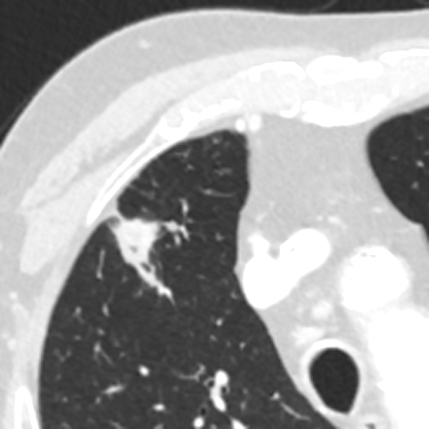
Thoracic CT, eight enlarged axial slices from top to bottom, lung window (level -550, width 1400 HU).
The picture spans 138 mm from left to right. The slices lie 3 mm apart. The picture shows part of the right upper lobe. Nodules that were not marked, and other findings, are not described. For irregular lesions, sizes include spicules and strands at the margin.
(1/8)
There is a solid mass in the right upper lobe, measuring about 14 by 13 mm. It is larger on the slices below.
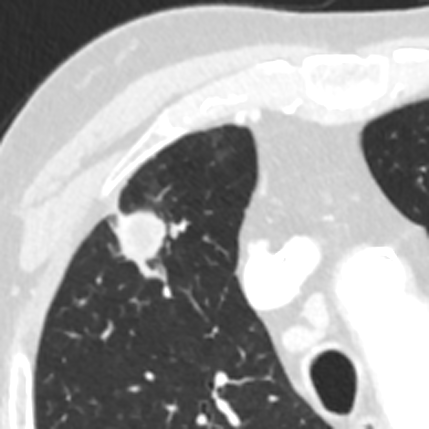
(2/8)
At this level it is about 17 by 15 mm. It is larger on the slices below.
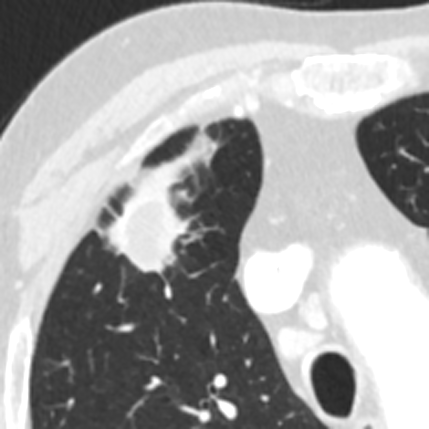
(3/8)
It measures about 34 by 23 mm on this slice.
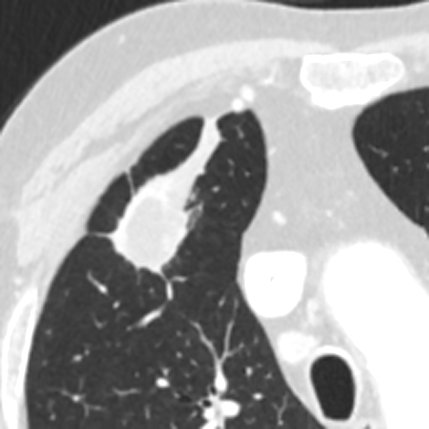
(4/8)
At this level it is about 53 by 20 mm. It is dense throughout, with no ground-glass part.
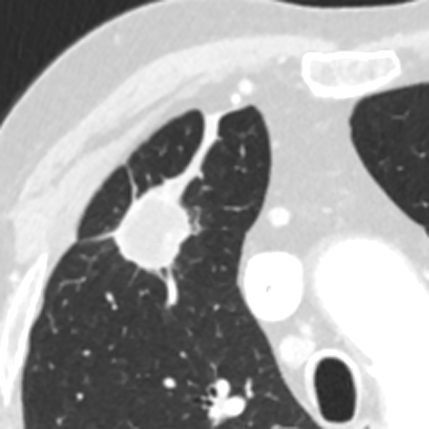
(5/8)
About 57 by 21 mm here.
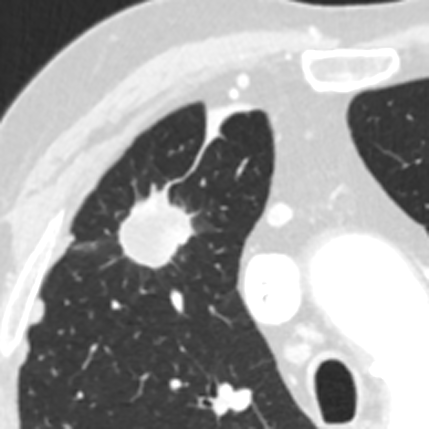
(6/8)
It measures about 25 by 23 mm on this slice.
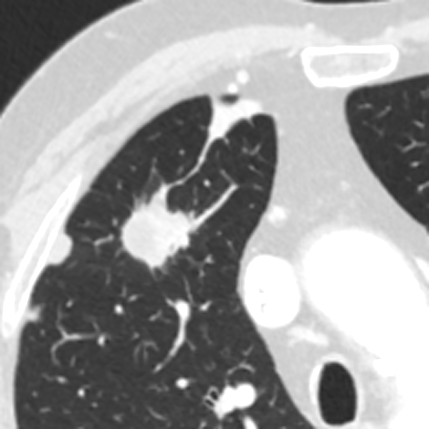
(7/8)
It measures about 26 by 21 mm on this slice. It is larger on the slices above.
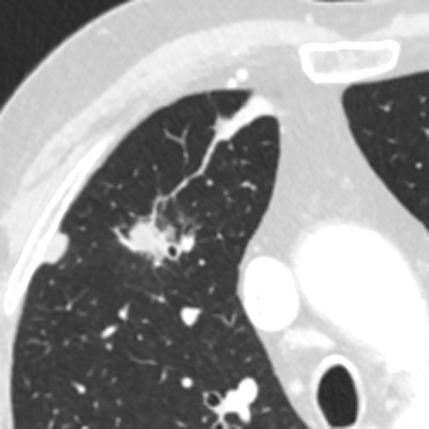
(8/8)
About 15 by 9 mm here. It is larger on the slices above.
Conclusion: Solid mass in the right upper lobe. It measures 53 by 20 mm on its widest slice and 25 mm from top to bottom, volume about 8 mL.